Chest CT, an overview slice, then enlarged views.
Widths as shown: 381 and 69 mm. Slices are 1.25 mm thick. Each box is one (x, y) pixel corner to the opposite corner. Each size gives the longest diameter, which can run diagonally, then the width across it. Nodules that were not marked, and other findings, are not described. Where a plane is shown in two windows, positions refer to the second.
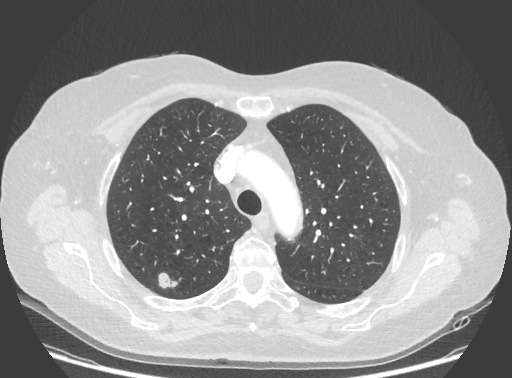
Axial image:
This slice shows a solid nodule of about 1.5 x 1.0 cm in the right upper zone, posteriorly, subpleural. It lies within (159, 274) to (177, 288).
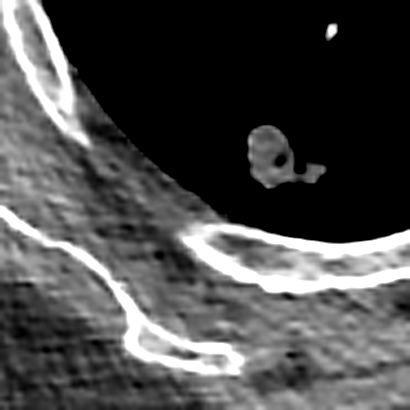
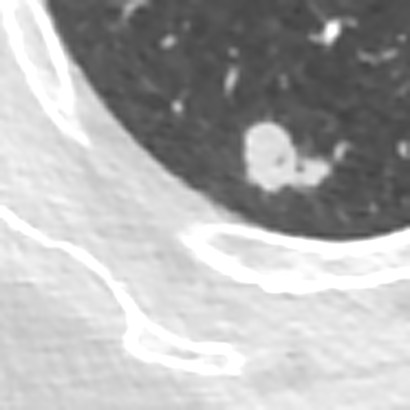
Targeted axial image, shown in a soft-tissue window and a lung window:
The nodule measures about 1.5 x 1.0 cm here. It is of uniform soft-tissue density and hides the vessels within it. It lies about 5 mm from the chest wall pleura. Its bounding box is (247, 128) to (330, 193).
Impression: Solid nodule in the upper zone of the right lung, up to 1.5 cm on these images.